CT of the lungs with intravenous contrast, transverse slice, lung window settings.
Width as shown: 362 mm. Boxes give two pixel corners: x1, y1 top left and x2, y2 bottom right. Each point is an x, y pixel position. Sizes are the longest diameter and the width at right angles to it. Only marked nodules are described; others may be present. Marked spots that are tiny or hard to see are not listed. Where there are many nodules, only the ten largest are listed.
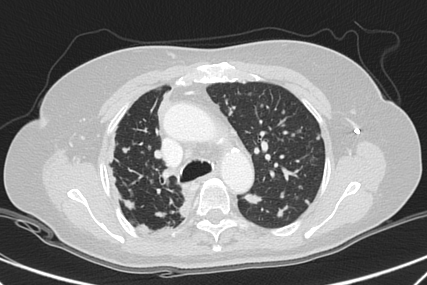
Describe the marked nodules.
This slice shows many nodules. (1) 0.5 x 0.3 cm nodule, anteriorly, at (226, 101). (2) 0.6 x 0.3 cm nodule, anteriorly, at (231, 113). (3) Solid nodule, 1.8 x 0.9 cm, in the left upper zone, posterior, within x1=242 y1=194 x2=262 y2=204. (4) 0.8 x 0.6 cm cluster of touching nodules or irregular nodule in the upper zone of the left lung, posterior, within x1=277 y1=208 x2=283 y2=217. (5) 0.4 x 0.3 cm nodule in the left upper lung, anterior, at (283, 113). (6) 0.4 x 0.3 cm nodule in the upper zone of the left lung, surrounded by aerated lung, at (293, 134). (7) 0.4 x 0.4 cm nodule in the left lung, surrounded by aerated lung, at (297, 171). (8) 0.4 x 0.3 cm nodule in the left upper zone, posterior, at (300, 187). (9) Nodule, 0.6 x 0.5 cm, in the upper zone of the left lung, posteriorly, in contact with the chest wall pleura, within x1=305 y1=199 x2=311 y2=205. (10) Nodule, 0.6 x 0.4 cm, in the left mid lung, at (318, 138).